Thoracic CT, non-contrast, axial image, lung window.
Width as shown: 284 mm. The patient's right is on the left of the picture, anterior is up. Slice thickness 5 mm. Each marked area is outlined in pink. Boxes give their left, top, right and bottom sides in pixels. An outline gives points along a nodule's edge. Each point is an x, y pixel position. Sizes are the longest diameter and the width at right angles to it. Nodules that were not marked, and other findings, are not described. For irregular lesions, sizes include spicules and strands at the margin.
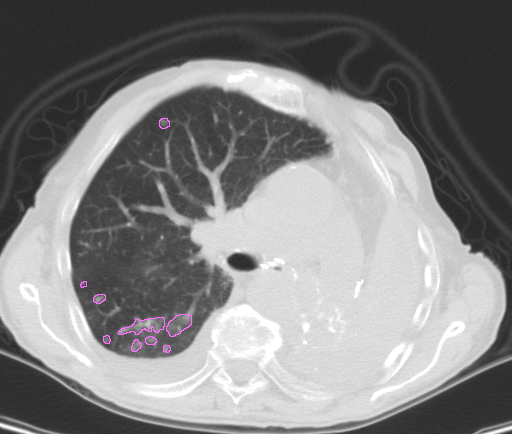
This slice shows at least nine nodules. (1) Nodule, 3 mm, in the right lung, posterior, peripheral, at (83, 284). (2) 6 by 4 mm nodule in the right lung, posterior, subpleural, within left=94, top=295, right=104, bottom=302. (3) Nodule, 4 mm, in the right lung, posteriorly, peripheral, at (106, 339). (4) Nodule, 6 by 4 mm, in the right lung, posteriorly, subpleural, within left=132, top=340, right=140, bottom=350. (5) Irregular nodule or cluster of touching nodules, 26 by 10 mm, in the right lung, posteriorly, close to the pleura, outline (163, 319) (157, 318) (144, 321) (136, 320) (131, 327) (122, 329) (119, 333) (134, 330) (137, 333) (144, 327) (150, 330) (151, 325) (157, 331) (159, 328) (162, 328). (6) 5 mm lesion in the right lung, posterior, peripheral, within left=146, top=337, right=155, bottom=343. (7) 5 mm nodule in the right lung, anteriorly, peripheral, within left=160, top=119, right=168, bottom=127. (8) 3 mm nodule in the right lung, posterior, close to the pleura, at (166, 348). (9) 15 by 8 mm nodule, posteriorly, peripheral, outline (190, 316) (180, 315) (171, 321) (167, 327) (170, 334) (173, 335) (190, 323).